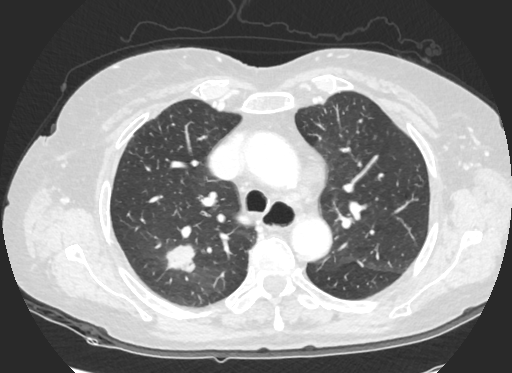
Thoracic CT with intravenous contrast, axial image, lung window.
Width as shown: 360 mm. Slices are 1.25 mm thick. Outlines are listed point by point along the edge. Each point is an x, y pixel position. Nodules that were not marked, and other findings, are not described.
Solid lung nodule in the right lung, posterior, away from the chest wall, about 22 x 21 mm. Its edge follows 167,254 168,267 179,268 189,272 194,269 195,265 192,264 194,252 191,246 180,245 171,250.